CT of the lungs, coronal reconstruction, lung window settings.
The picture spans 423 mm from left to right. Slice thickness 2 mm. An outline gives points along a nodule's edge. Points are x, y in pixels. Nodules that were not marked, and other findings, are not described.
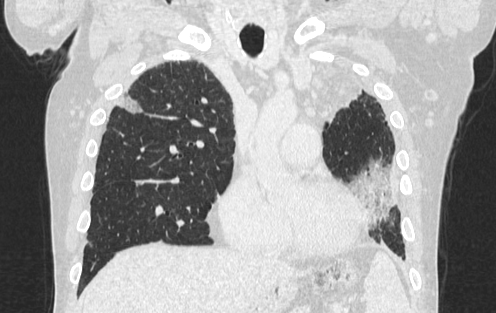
- Findings: There is a pulmonary nodule in the right upper zone, measuring about 22 by 13 mm.
- Position: Its edge follows 118,103 120,107 124,107 130,112 141,112 142,111 140,104 137,103 136,101 133,101 130,96 124,97 122,102.